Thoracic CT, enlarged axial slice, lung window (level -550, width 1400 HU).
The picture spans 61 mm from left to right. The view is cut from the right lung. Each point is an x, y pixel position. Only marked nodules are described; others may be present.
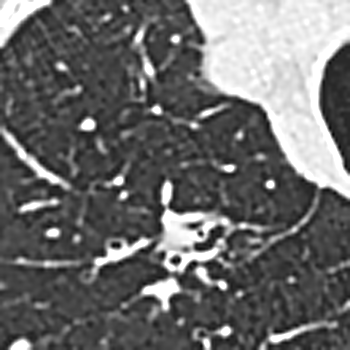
- Findings: There is a solid nodule in the right lung, measuring about 6 x 4 mm.
- Position: (180, 236).